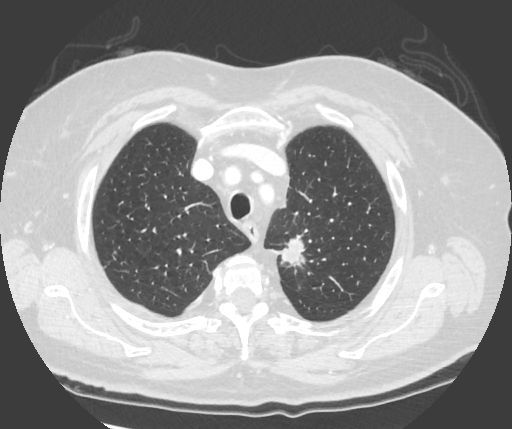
Chest CT, contrast-enhanced, axial image, lung window (level -600, width 1600 HU).
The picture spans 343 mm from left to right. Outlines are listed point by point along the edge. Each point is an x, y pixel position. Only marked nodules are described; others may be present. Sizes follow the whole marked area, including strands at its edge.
On this image: Solid pulmonary nodule in the left upper lobe, about 20 by 17 mm. Its edge follows 299,237 292,239 288,244 289,247 285,250 276,251 282,254 283,261 291,264 299,261 300,253 304,251 303,244.